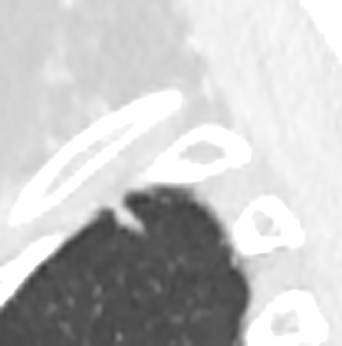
CT of the chest, enlarged sagittal reformatted image, lung window.
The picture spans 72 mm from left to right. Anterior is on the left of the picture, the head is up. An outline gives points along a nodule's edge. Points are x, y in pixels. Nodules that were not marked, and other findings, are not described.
{"findings": "There is a nodule in the lung, measuring about 9 by 4 mm.", "position": "Its edge follows 114,205 116,218 135,232 145,231 146,223 132,209."}